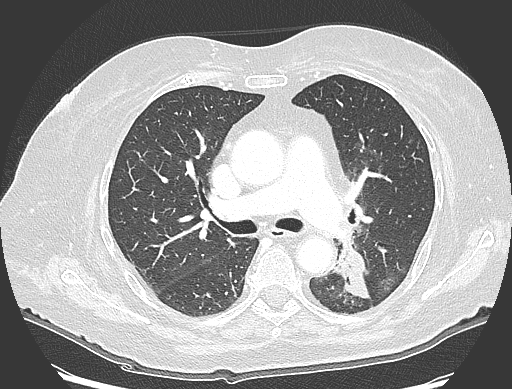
CT of the chest, three axial slices from top to bottom, lung window settings.
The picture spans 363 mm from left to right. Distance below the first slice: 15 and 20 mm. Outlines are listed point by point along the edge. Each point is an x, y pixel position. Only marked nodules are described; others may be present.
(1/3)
Solid mass in the mid zone of the left lung, posterior, against the mediastinum or hilum, about 44 x 23 mm. Its edge follows 345,242 336,264 332,269 335,274 343,278 346,283 346,289 349,292 368,300 370,299 370,294 363,277 363,260 351,249 349,244.
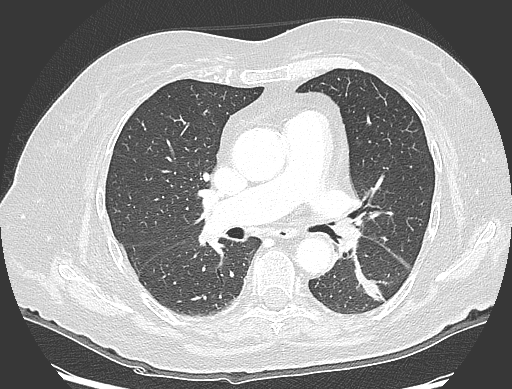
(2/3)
The mass measures about 27 x 10 mm here. It is larger on the slices above. Outline: 357,267 356,275 365,293 375,297 376,295 382,295 377,289 375,283 364,275.
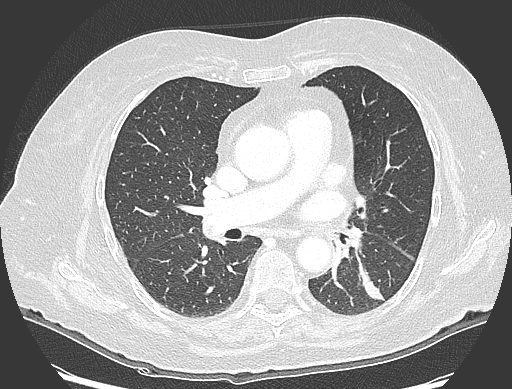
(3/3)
The mass measures about 22 x 10 mm here. It is larger on the slices above. Its outline runs through 364,275 362,285 366,293 373,298 383,299 378,286 370,281 366,275.
Impression: Solid mass in the left mid zone, up to 44 mm on these images.